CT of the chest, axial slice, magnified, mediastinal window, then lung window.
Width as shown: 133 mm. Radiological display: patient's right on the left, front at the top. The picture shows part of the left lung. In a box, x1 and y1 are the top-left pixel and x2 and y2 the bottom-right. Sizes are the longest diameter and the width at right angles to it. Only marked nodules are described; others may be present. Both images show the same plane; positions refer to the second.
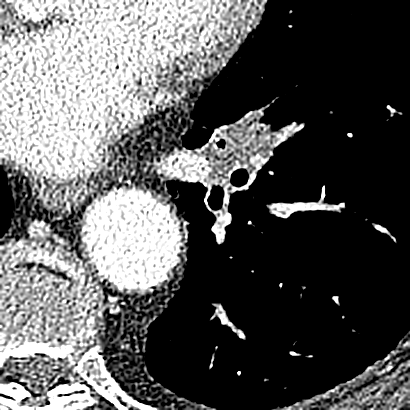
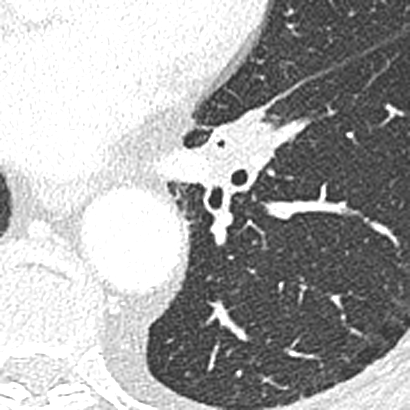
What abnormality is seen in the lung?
This slice shows a solid mass of about 30 by 20 mm in the left lung.
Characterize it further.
On the soft-tissue window it remains visible, about 70 HU.
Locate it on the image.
Its bounding box is x1=202 y1=112 x2=285 y2=191.